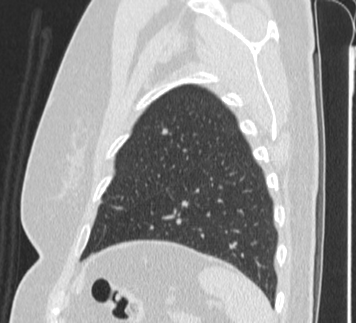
Thoracic CT, sagittal reformat, lung window settings.
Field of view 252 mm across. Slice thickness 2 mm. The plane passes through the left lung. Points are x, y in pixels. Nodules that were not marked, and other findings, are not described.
- Findings: This plane shows a nodule of about 0.5 x 0.4 cm in the left lung.
- Position: (165, 132).
- Impression: Left lung: nodule, 0.5 cm.